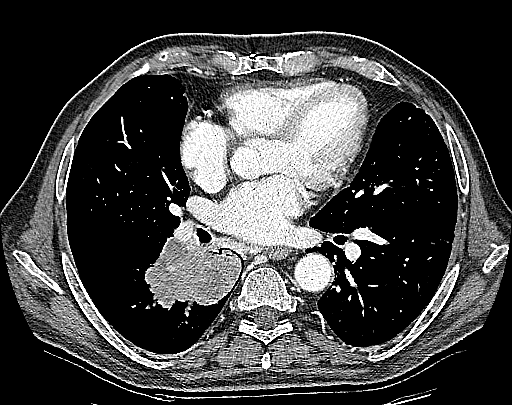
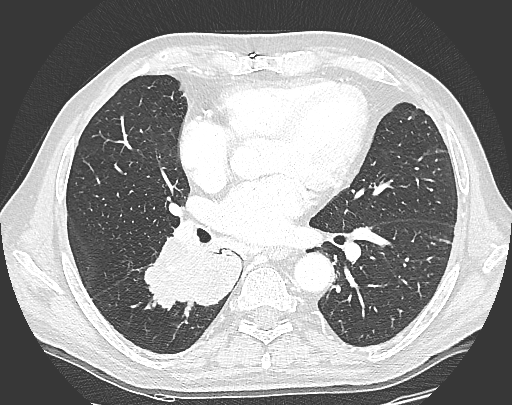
Thoracic CT, transverse slice, mediastinal window, then lung window.
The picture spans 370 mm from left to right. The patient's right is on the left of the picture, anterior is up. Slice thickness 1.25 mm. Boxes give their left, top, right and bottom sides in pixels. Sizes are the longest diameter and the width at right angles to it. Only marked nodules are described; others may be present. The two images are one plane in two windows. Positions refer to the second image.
Description: A solid mass is seen in the right mid lung, abutting the mediastinal or hilar structures; it measures about 71 x 60 mm on this slice. Location on the image: left=145, top=237, right=240, bottom=317.
Impression: 71 mm solid mass in the right mid zone.